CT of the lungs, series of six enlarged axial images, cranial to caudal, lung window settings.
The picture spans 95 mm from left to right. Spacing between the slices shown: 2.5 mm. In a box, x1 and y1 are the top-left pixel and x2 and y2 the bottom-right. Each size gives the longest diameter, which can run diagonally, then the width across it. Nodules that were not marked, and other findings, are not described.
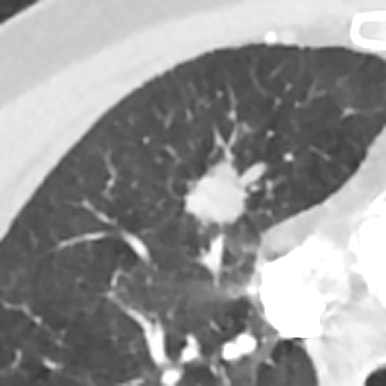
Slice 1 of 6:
A solid nodule is seen in the lung; it measures about 16 x 13 mm on this slice. Position: x1=190 y1=161 x2=242 y2=227.
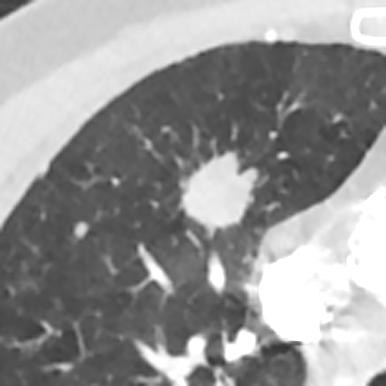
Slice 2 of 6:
A solid nodule is seen in the lung; it measures about 20 x 17 mm on this slice. It is of uniform soft-tissue density and hides the vessels within it. Its bounding box is x1=184 y1=158 x2=250 y2=230.
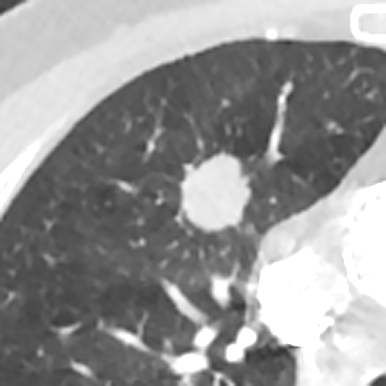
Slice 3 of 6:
There is a solid nodule in the lung, measuring about 19 x 17 mm. Position: x1=181 y1=158 x2=245 y2=230.
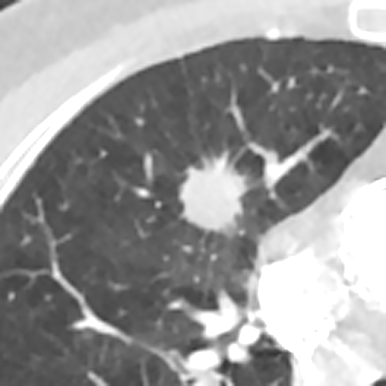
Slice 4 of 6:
This slice shows a solid nodule of about 16 x 15 mm in the lung. Location on the image: x1=184 y1=173 x2=243 y2=224.
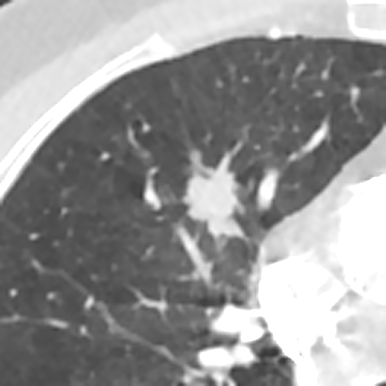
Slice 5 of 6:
There is a solid nodule in the lung, measuring about 15 x 12 mm. Position: x1=187 y1=167 x2=236 y2=221.
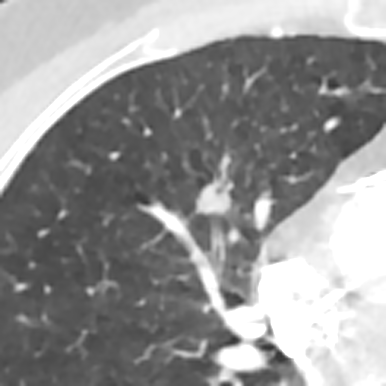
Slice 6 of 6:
Solid nodule in the lung, about 8 mm. It lies within x1=197 y1=187 x2=227 y2=210.
Conclusion: Solid nodule in the lung, up to 20 mm on these images.